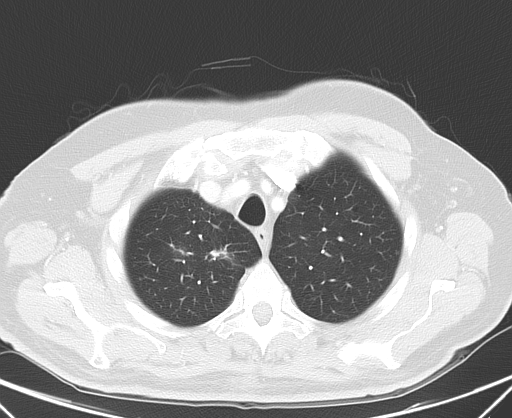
Thoracic CT, series of three axial images, cranial to caudal, lung window (level -600, width 1500 HU).
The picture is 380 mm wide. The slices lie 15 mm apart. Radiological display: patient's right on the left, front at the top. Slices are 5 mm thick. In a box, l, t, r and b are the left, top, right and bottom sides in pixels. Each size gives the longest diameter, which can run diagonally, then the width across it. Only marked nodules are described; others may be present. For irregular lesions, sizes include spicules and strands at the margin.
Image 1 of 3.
No nodule is recorded at this level.
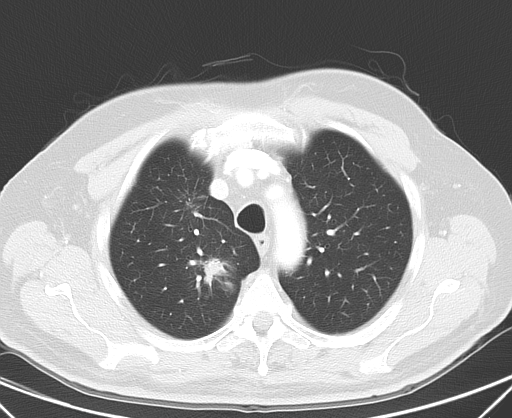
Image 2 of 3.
This slice shows a solid nodule of about 21 by 19 mm in the right upper lobe, surrounded by aerated lung. Its bounding box is l=204, t=260, r=228, b=287.
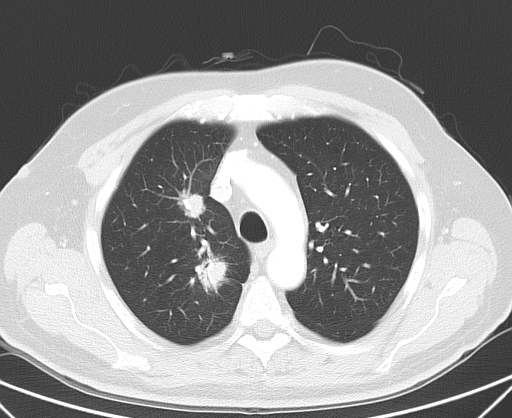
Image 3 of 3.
Two nodules are seen on this slice. (1) Solid nodule, 16 by 11 mm, in the right upper lobe, within l=189, t=196, r=205, b=216. (2) 17 by 12 mm solid nodule in the right upper lobe, within l=210, t=262, r=226, b=283.
Conclusion: Two nodules are seen on these slices in the right lung.